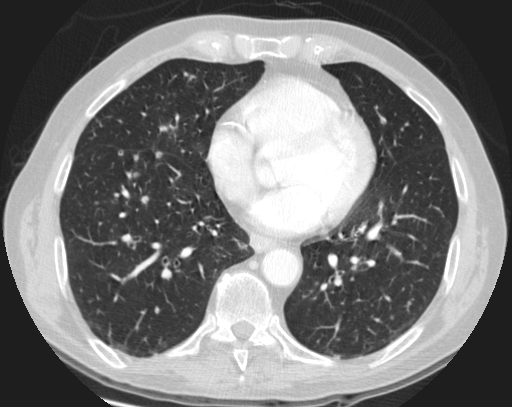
Thoracic CT, seven axial slices from top to bottom, lung window.
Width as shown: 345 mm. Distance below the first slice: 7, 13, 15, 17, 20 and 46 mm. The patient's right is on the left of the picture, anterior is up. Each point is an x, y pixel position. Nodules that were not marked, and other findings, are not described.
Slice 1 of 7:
Four nodules are seen on this slice. (1) Nodule, 5 mm, in the lower zone of the right lung, at (120, 152). (2) 5 mm solid nodule in the right lower lung, at (136, 157). (3) Nodule, 5 mm, in the lower zone of the right lung, at (158, 155). (4) Nodule, 6 by 4 mm, in the right lower zone, anteriorly, surrounded by aerated lung, at (163, 129).
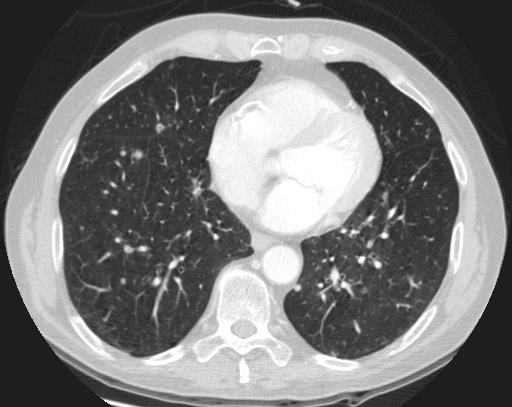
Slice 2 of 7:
There are six pulmonary nodules on this slice. (1) 5 mm nodule in the right lower lung, at (123, 152). (2) 5 mm nodule in the lower zone of the right lung, posterior, surrounded by aerated lung, at (123, 281). (3) 6 mm solid nodule in the lower zone of the right lung, at (139, 154). (4) 6 mm nodule in the right lower lung, anteriorly, away from the chest wall, at (160, 127). (5) Nodule, 4 mm, in the left lower zone, posteriorly, at (297, 290). (6) Nodule, 5 mm, in the lower zone of the left lung, at (344, 231).
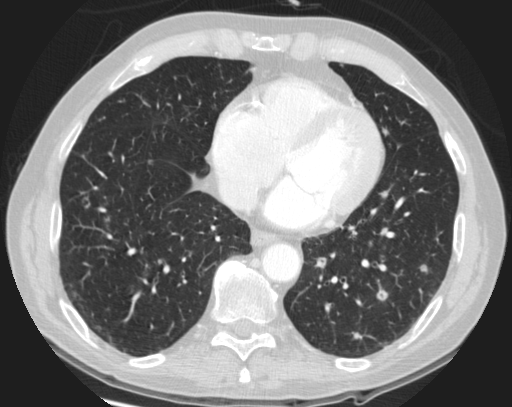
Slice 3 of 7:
Five nodules are seen on this slice. (1) Solid nodule, 10 by 9 mm, in the left lower lobe, surrounded by aerated lung, at (321, 263). (2) 5 mm nodule in the lower zone of the left lung, away from the chest wall, at (332, 256). (3) 9 mm nodule in the lower zone of the left lung, posterior, away from the chest wall, at (382, 295). (4) Nodule, 6 by 4 mm, in the left lower lung, anterior, at (386, 131). (5) Nodule, 6 by 4 mm, in the lower zone of the left lung, at (424, 270).
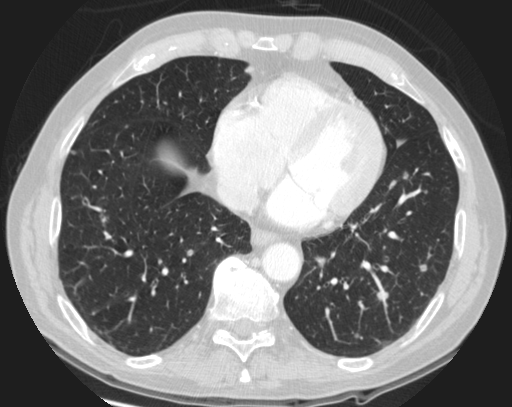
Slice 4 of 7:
This slice shows four pulmonary nodules. (1) 7 by 4 mm nodule in the right lower lung, away from the chest wall, at (190, 252). (2) Solid nodule, 6 mm, in the left lower lobe, at (321, 261). (3) 8 by 6 mm nodule in the left lower zone, posteriorly, away from the chest wall, at (383, 295). (4) 6 mm nodule in the left lower lung, at (424, 269).
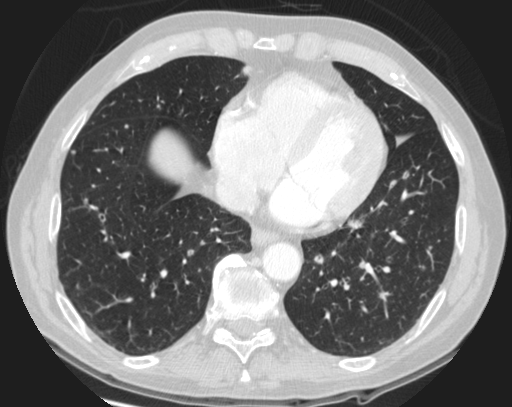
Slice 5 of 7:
This slice shows four pulmonary nodules. (1) 4 mm nodule in the lower zone of the right lung, abutting the pleura, at (73, 152). (2) Solid nodule, 7 by 5 mm, in the left lower lobe, at (319, 260). (3) Nodule, 5 mm, in the lower zone of the left lung, at (354, 224). (4) Nodule, 7 by 5 mm, in the lower zone of the left lung, posteriorly, at (382, 295).
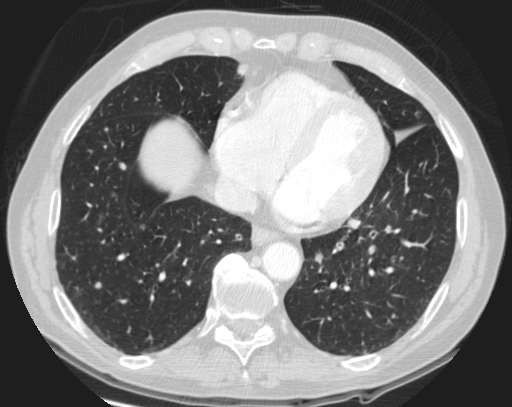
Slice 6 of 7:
Seven nodules are seen on this slice. (1) Nodule, 6 mm, in the right lower lung, posteriorly, surrounded by aerated lung, at (97, 285). (2) 5 mm nodule in the right lower lung, at (123, 166). (3) Solid nodule, 6 mm, in the left lower lobe, at (319, 259). (4) 7 by 5 mm nodule in the lower zone of the left lung, surrounded by aerated lung, at (340, 245). (5) Nodule, 12 by 9 mm, in the lower zone of the left lung, at (354, 224). (6) Nodule, 6 mm, in the left lower lung, surrounded by aerated lung, at (371, 250). (7) Nodule, 7 mm, in the lower zone of the left lung, away from the chest wall, at (373, 235).
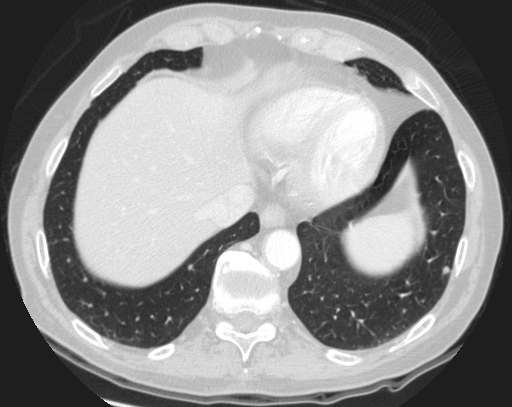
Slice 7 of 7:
This slice shows two pulmonary nodules. (1) 7 mm nodule in the right lower lung, posteriorly, at (191, 267). (2) Nodule, 7 by 5 mm, in the left lower zone, posterior, against the costal pleura, at (445, 270).
Conclusion: Multiple pulmonary nodules in both lungs.